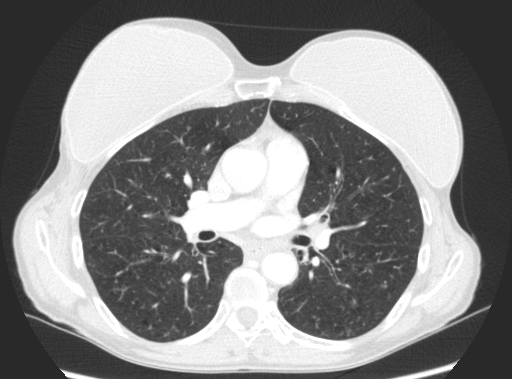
Thoracic CT, six axial slices from top to bottom, lung window.
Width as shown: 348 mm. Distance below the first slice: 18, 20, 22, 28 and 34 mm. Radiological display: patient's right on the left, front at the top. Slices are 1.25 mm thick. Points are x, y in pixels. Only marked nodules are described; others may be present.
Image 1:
This slice shows two pulmonary nodules. (1) Nodule, 4 mm, in the mid zone of the right lung, anteriorly, subpleural, at (189, 128). (2) 4 mm nodule in the left mid zone, posteriorly, at (386, 286).
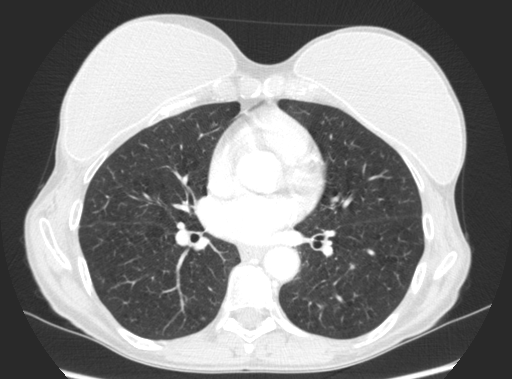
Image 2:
A nodule is seen in the right mid lung, posterior, subpleural; it measures about 4 mm on this slice. It lies at (203, 319).
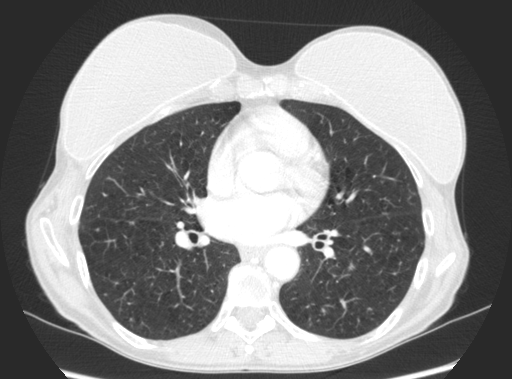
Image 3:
There are four pulmonary nodules on this slice. (1) 4 by 2 mm nodule in the right lung, at (97, 229). (2) Nodule, 3 mm, in the right lung, posteriorly, subpleural, at (105, 294). (3) 3 mm nodule in the right lung, posteriorly, close to the pleura, at (130, 319). (4) 5 by 3 mm nodule in the right lung, surrounded by aerated lung, at (131, 223).
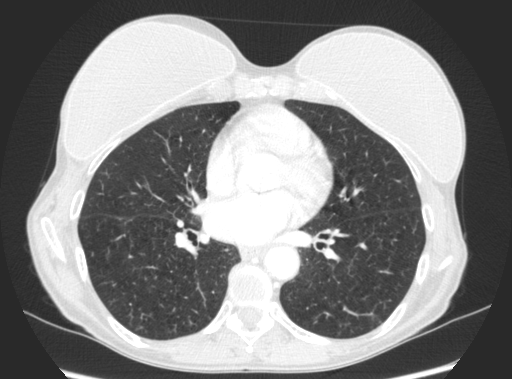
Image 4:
There is a nodule in the right lung, away from the chest wall, measuring about 4 mm. Location on the image: (129, 256).
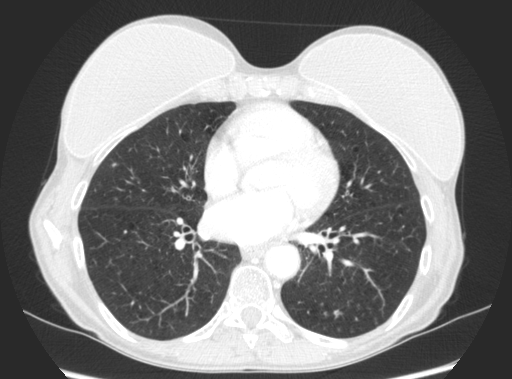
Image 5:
Three nodules are seen on this slice. (1) Nodule, 4 mm, in the right lung, anterior, subpleural, at (114, 165). (2) 4 mm nodule in the left lung, posterior, at (326, 313). (3) Nodule, 7 mm, in the left lung, posteriorly, at (338, 313).
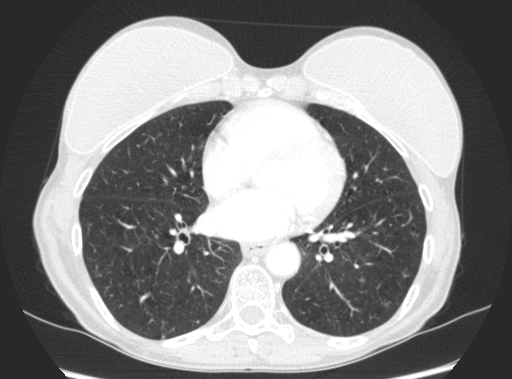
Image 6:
Two nodules are seen on this slice. (1) 3 mm nodule in the right lung, posteriorly, in contact with the chest wall pleura, at (163, 337). (2) Nodule, 3 mm, in the right lung, posteriorly, close to the pleura, at (197, 321).
IMPRESSION: Multiple pulmonary nodules in both lungs.